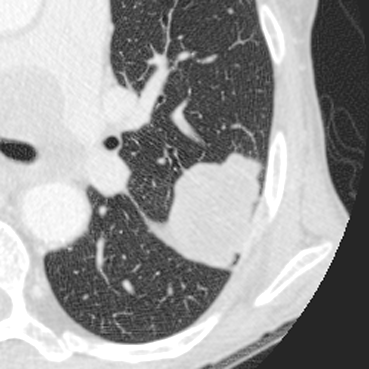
CT of the lungs, enlarged transverse slice, lung window (level -500, width 1500 HU).
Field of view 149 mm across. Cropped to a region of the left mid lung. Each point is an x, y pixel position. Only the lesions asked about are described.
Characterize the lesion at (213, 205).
Solid mass in the left mid zone, about 47 by 39 mm.